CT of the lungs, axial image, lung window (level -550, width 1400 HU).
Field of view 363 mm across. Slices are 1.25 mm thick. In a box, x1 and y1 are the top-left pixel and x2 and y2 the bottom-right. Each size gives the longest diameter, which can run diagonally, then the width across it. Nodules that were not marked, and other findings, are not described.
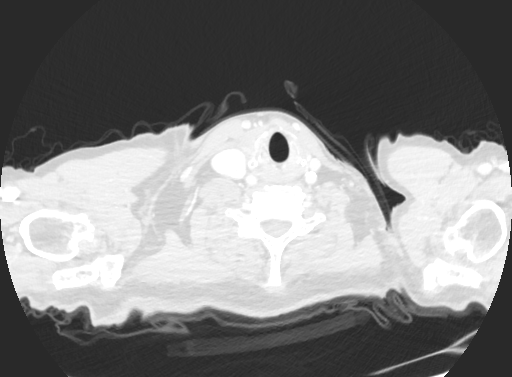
{"findings": "Solid lesion in the right upper lung, about 2.0 x 1.1 cm.", "position": "It lies within x1=161 y1=135 x2=183 y2=156."}